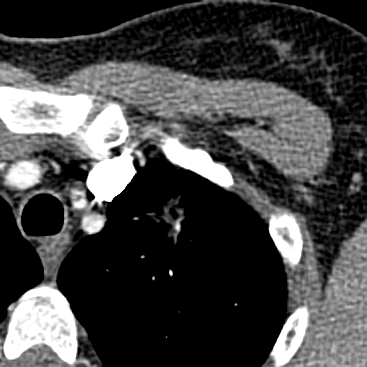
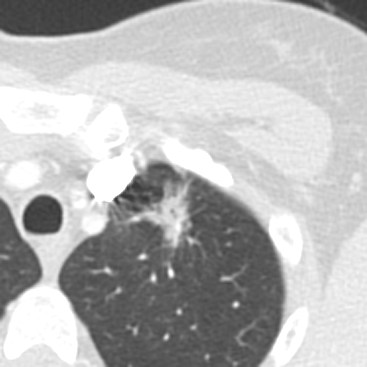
CT of the chest, axial image, magnified, shown in a soft-tissue window and a lung window.
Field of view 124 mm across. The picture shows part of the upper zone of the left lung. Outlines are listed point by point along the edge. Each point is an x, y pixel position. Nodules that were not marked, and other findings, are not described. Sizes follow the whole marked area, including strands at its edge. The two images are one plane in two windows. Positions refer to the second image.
FINDINGS: This slice shows a pulmonary nodule of about 28 by 22 mm in the upper zone of the left lung. Its outline runs through (178, 166) (175, 167) (180, 177) (166, 179) (162, 195) (129, 220) (142, 220) (158, 227) (161, 248) (183, 244) (192, 226) (192, 178).
Summary: Pulmonary nodule in the left upper lung, 28 mm.